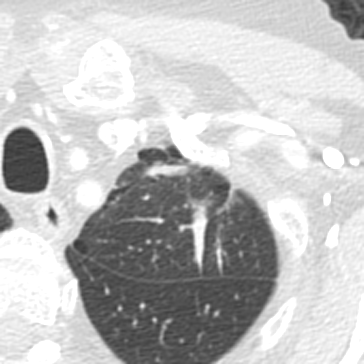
Thoracic CT, seven enlarged axial slices from top to bottom, lung window settings.
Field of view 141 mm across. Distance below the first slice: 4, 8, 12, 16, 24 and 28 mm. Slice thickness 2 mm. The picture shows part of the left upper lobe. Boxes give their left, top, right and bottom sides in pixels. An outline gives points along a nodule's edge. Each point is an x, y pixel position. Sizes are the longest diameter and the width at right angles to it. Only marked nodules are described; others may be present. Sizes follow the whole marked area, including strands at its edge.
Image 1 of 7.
Band-like opacity in the left upper lobe, about 2.1 x 0.5 cm. Position: left=193, top=208, right=205, bottom=261.
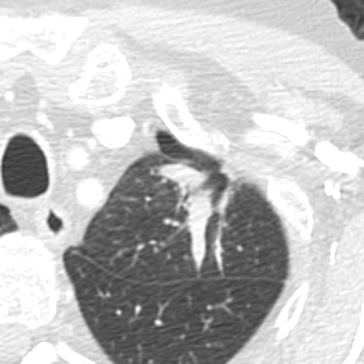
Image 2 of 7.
At this level it is about 4.1 x 1.8 cm. Outline: (167, 166) (160, 171) (176, 180) (183, 194) (187, 190) (190, 236) (197, 267) (205, 254) (205, 223) (212, 210) (210, 195) (201, 189) (208, 176) (185, 166).
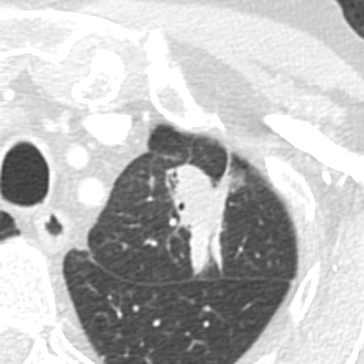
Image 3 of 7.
It measures about 4.2 x 2.2 cm on this slice. It is of uniform soft-tissue density and hides the vessels within it. Position: left=175, top=166, right=229, bottom=272.
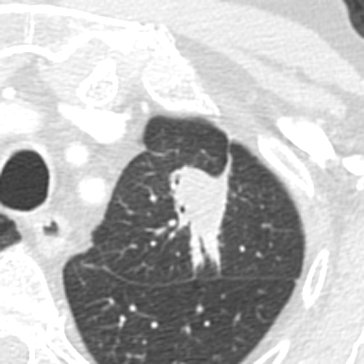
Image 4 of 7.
It measures about 3.9 x 2.5 cm on this slice. It lies within left=172, top=167, right=227, bottom=264.
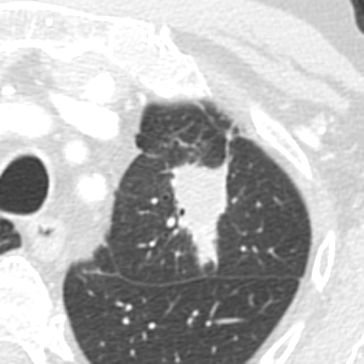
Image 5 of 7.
At this level it is about 3.9 x 2.6 cm. Position: left=172, top=165, right=225, bottom=262.
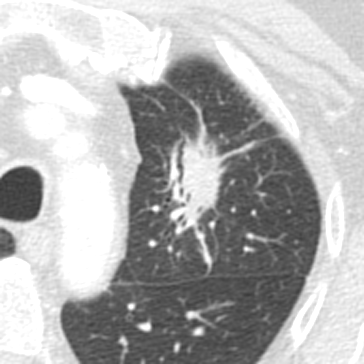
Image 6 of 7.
It measures about 3.0 x 1.5 cm on this slice. Position: left=183, top=147, right=221, bottom=225.
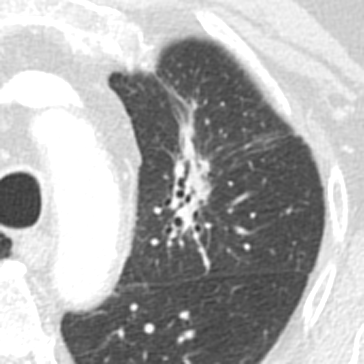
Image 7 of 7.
About 4.1 x 1.2 cm here. Location on the image: left=177, top=125, right=208, bottom=229.
Impression: Solid mass in the left upper lobe, up to 4.2 cm on these images.